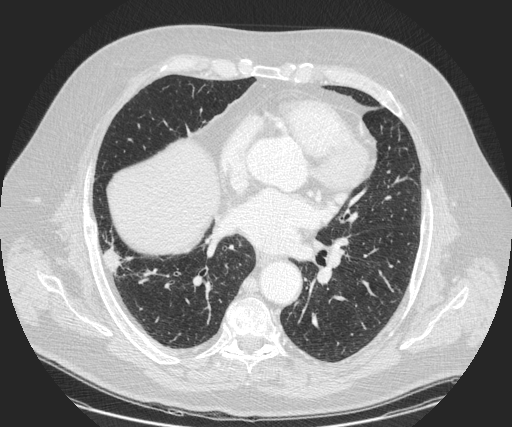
Thoracic CT, axial slice at the level of the lower lung zones, lung window (level -500, width 1500 HU).
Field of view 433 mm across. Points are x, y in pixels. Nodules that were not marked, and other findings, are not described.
This slice shows a solid nodule of about 18 by 13 mm in the right lower zone, abutting the pleura. It is of uniform soft-tissue density and hides the vessels within it. Position: (112, 260).